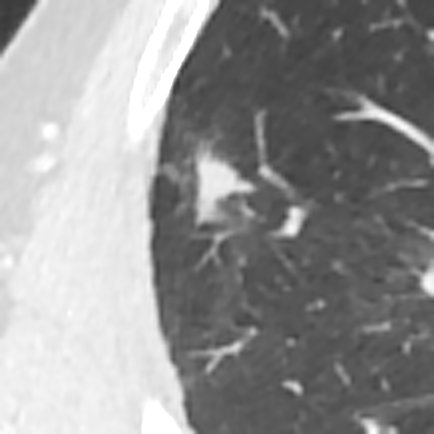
CT of the chest, enlarged transverse slice, lung window.
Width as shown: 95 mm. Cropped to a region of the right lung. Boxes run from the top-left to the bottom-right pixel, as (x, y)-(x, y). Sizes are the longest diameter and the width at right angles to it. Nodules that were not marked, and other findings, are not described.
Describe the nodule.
Solid pulmonary nodule in the right lung, about 10 by 8 mm. It is larger on the slices above.
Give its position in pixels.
It lies within (199, 163)-(236, 204).